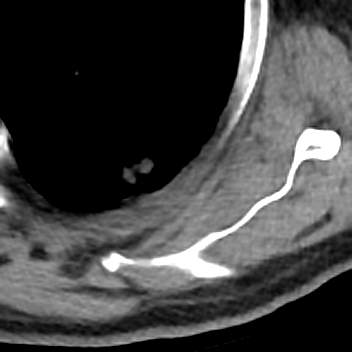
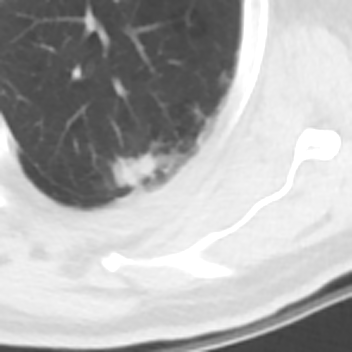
Thoracic CT, enlarged transverse slice, mediastinal window, then lung window.
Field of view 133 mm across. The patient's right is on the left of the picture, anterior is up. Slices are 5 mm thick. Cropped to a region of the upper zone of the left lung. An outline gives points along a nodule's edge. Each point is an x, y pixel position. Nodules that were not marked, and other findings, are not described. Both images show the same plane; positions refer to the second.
An irregular mass is seen in the left upper zone, abutting the pleura; it measures about 3.0 x 1.5 cm on this slice. Outline: 187,153 175,145 157,154 156,148 162,143 153,143 137,155 115,157 109,164 109,171 118,187 136,187 154,179 158,173 169,176 187,160.